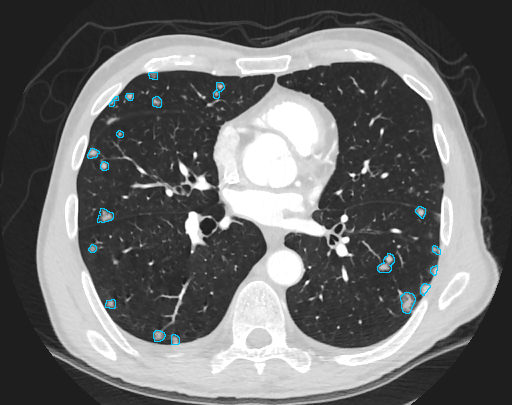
Thoracic CT with intravenous contrast, axial slice, lung window settings.
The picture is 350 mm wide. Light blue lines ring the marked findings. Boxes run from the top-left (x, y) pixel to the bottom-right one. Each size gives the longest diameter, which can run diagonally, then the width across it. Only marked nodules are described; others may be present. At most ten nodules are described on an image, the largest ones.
On this image: This slice shows many nodules. (1) 7 by 5 mm pulmonary nodule in the right lung, within (88, 149) to (98, 157). (2) Pulmonary nodule, 11 by 9 mm, in the right lung, within (98, 209) to (112, 221). (3) 6 mm pulmonary nodule in the mid zone of the right lung, posteriorly, within (106, 300) to (114, 307). (4) 7 mm pulmonary nodule in the right lung, anteriorly, within (153, 97) to (160, 106). (5) 8 by 6 mm pulmonary nodule in the mid zone of the right lung, posteriorly, within (154, 331) to (164, 340). (6) Cluster of touching nodules or irregular nodule, 5 mm, in the right lung, anteriorly, subpleural, within (214, 83) to (223, 97). (7) 14 by 8 mm pulmonary nodule in the left lung, surrounded by aerated lung, within (378, 254) to (393, 271). (8) Pulmonary nodule, 14 by 9 mm, in the left lung, posteriorly, within (401, 293) to (414, 312). (9) 7 by 5 mm pulmonary nodule in the left lung, close to the pleura, within (416, 207) to (424, 217). (10) Pulmonary nodule, 7 by 4 mm, in the left lung, posterior, abutting the pleura, within (421, 284) to (429, 294).
Impression: Multiple pulmonary nodules in both lungs, up to 14 mm here.